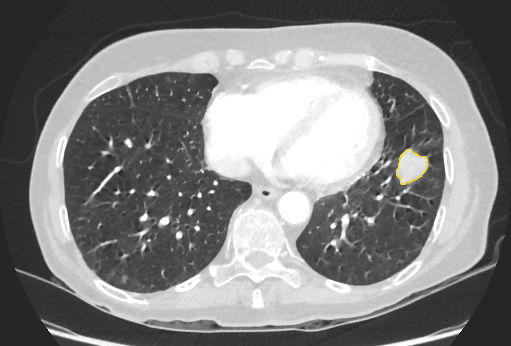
Thoracic CT, contrast-enhanced, axial slice, lung window.
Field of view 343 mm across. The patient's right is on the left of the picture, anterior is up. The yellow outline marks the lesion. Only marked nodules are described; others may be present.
- Findings: Solid nodule in the left lower zone, about 23 by 18 mm.
- Impression: Left lower lung: solid nodule, 23 mm.